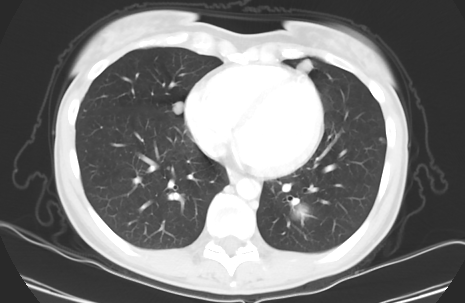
CT of the chest, axial image through the lower lungs, lung window.
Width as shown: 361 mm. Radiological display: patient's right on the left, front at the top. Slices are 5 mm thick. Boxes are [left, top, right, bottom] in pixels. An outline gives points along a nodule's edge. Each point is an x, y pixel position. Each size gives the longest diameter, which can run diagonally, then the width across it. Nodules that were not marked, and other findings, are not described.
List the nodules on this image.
This slice shows three pulmonary nodules. (1) 11 by 8 mm nodule in the right lower lung, within [173, 102, 182, 115]. (2) Solid nodule, 13 by 12 mm, in the left lower lobe, posterior, outline 300,204 295,207 293,211 293,215 296,219 302,220 308,215 309,211 305,205. (3) 12 by 12 mm nodule in the lower zone of the left lung, anteriorly, outline 304,59 299,63 297,68 307,73 312,68 312,65 309,59.